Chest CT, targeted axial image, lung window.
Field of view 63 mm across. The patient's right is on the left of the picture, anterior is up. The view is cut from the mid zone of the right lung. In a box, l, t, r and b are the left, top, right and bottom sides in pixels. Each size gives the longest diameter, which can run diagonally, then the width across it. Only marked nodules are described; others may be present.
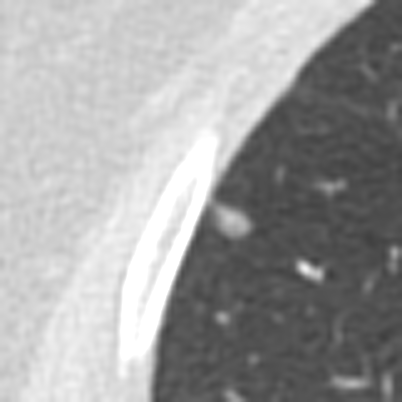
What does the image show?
This slice shows a pulmonary nodule of about 0.4 x 0.3 cm in the right mid zone. This slice passes near its upper edge.
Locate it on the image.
Position: l=224, t=213, r=247, b=232.